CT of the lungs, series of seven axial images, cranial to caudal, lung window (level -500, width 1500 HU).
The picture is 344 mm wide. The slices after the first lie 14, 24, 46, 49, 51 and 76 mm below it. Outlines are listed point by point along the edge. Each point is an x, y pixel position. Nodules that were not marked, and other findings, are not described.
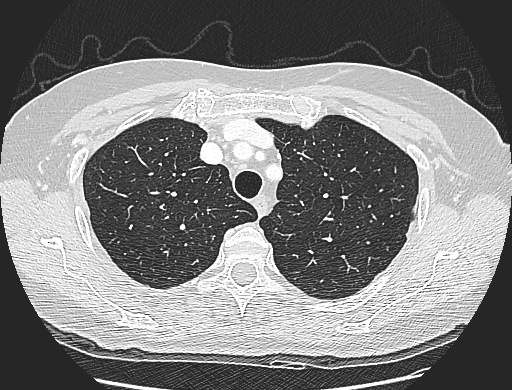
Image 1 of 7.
No nodule is recorded at this level.
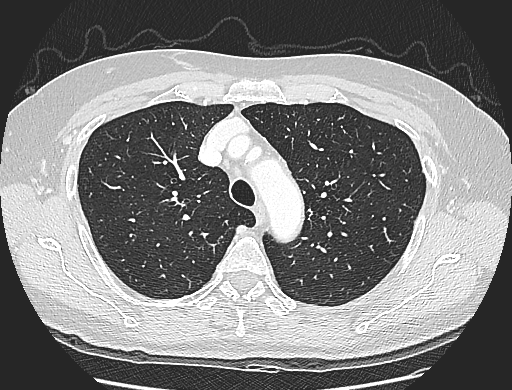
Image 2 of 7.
No nodule is marked on this slice.
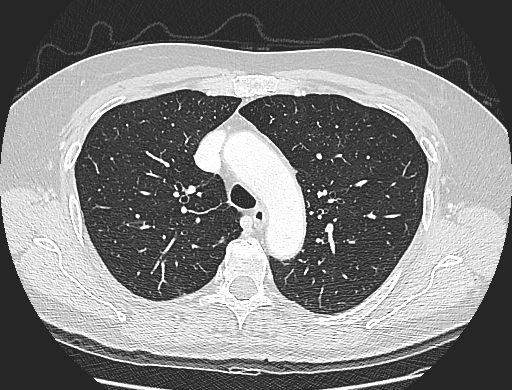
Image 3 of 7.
Nodule in the upper zone of the right lung, about 5 x 3 mm. Position: (222, 240).
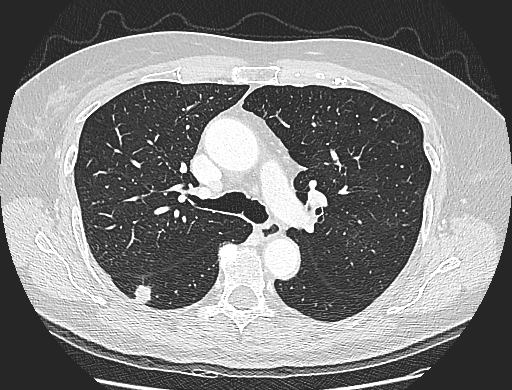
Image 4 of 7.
A solid nodule is seen in the right lung, posteriorly, in contact with the chest wall pleura; it measures about 14 x 12 mm on this slice. It is of uniform soft-tissue density and hides the vessels within it. Its outline runs through 139,286 134,293 134,300 136,302 145,304 147,301 150,300 150,288 149,286.
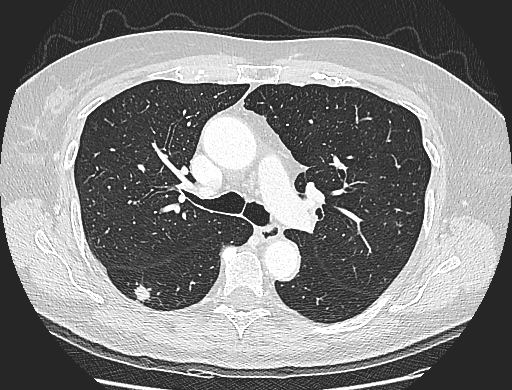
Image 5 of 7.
There is a solid nodule in the right lung, posterior, measuring about 12 x 9 mm. Outline: 140,284 135,289 135,293 139,299 145,301 149,298 149,293 145,287.
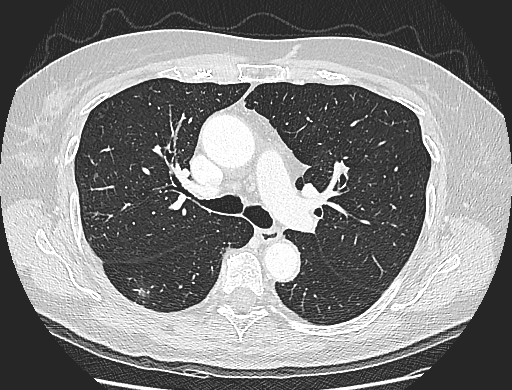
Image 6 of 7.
A solid nodule is seen in the right lung, posterior; it measures about 5 mm on this slice. This slice passes near its lower edge. Position: (142, 293).
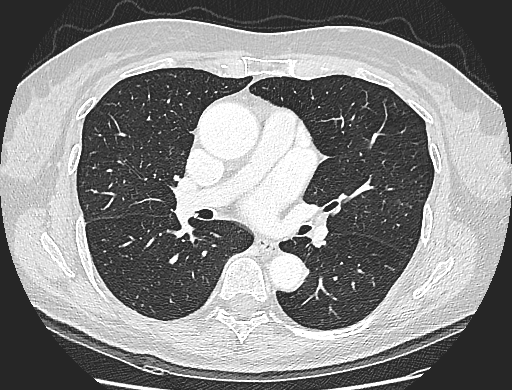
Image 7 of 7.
No marked nodule on this slice.
Impression: Two nodules are seen on these slices in the right lung.